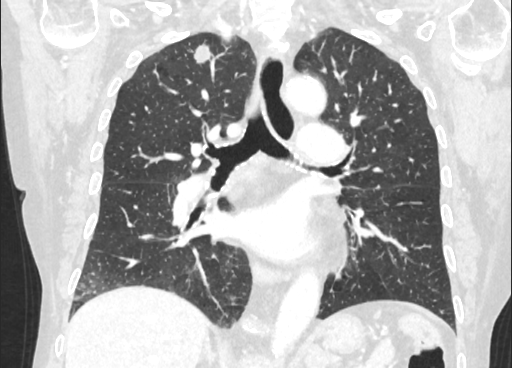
CT of the lungs with intravenous contrast, coronal reformat, lung window.
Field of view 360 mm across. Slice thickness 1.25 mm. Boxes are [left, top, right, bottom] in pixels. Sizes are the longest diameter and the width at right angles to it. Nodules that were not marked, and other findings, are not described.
Description: This plane shows a solid pulmonary nodule of about 1.4 x 1.1 cm in the right upper lobe. It is of uniform soft-tissue density and hides the vessels within it. Position: [195, 45, 211, 62].
Conclusion: Right upper lobe: solid pulmonary nodule, 1.4 cm.